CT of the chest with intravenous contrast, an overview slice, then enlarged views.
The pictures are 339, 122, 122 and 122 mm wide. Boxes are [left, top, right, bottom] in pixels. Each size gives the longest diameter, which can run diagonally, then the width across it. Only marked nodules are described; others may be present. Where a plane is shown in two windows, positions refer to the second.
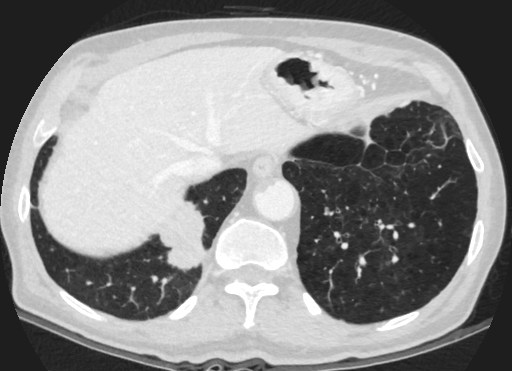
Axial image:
This slice shows a solid mass of about 43 by 28 mm in the right lower lobe. Location on the image: [161, 203, 205, 267].
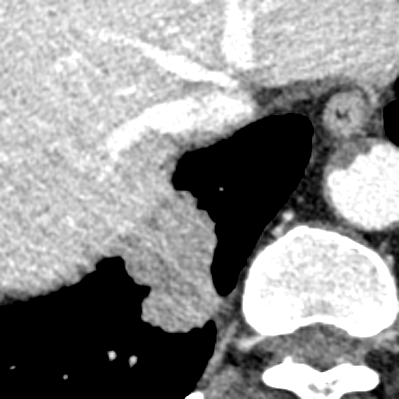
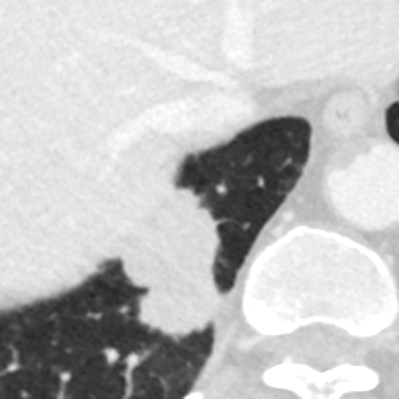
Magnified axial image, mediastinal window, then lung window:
Solid mass in the right lower lobe, about 43 by 28 mm. It is of uniform soft-tissue density and hides the vessels within it. It is of soft-tissue attenuation, about 80 HU. Position: [125, 192, 221, 331].
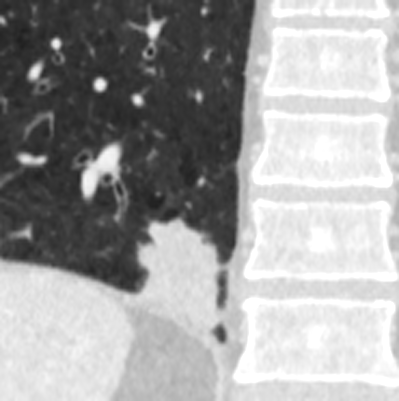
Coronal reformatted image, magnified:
This plane shows a solid mass of about 36 by 28 mm in the right lower lobe. It lies within [138, 225, 216, 325].
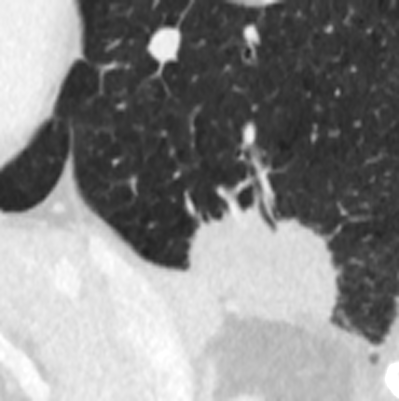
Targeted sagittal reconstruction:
Solid mass in the right lower lobe, about 49 by 32 mm. It lies within [191, 215, 335, 318].
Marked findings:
Solid mass in the right lower lobe. It has a volume of about 19 mL and a craniocaudal extent of 35 mm.